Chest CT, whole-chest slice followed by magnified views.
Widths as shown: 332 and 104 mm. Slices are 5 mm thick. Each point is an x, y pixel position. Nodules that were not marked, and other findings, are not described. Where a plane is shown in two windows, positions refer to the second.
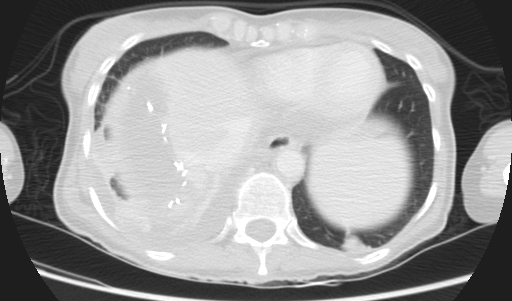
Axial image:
This slice shows two pulmonary lesions. (1) 40 by 13 mm band-like opacity in the right lung, posteriorly, at (101, 151). (2) Solid lesion, 23 by 11 mm, in the left lung, posterior, at (354, 244).
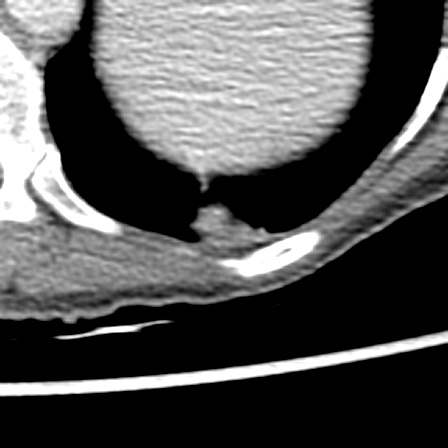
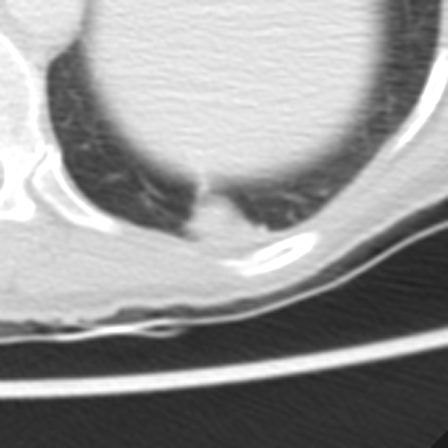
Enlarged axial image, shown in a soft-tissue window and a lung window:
There is a solid lesion in the left lung, measuring about 23 by 11 mm. It is dense throughout, with no ground-glass part. It is of soft-tissue attenuation, about 60 HU.
Impression: Two lesions are seen on these slices, one in each lung.